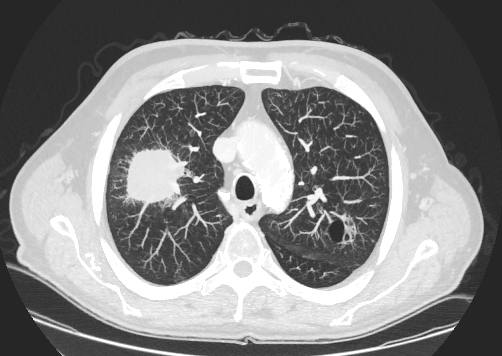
Chest CT, contrast-enhanced, axial MIP over 9 mm, lung window.
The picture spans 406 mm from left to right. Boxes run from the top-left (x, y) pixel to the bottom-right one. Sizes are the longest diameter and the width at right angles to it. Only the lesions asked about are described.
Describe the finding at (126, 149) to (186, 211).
Lobulated or irregular solid mass in the right upper zone, about 57 by 47 mm.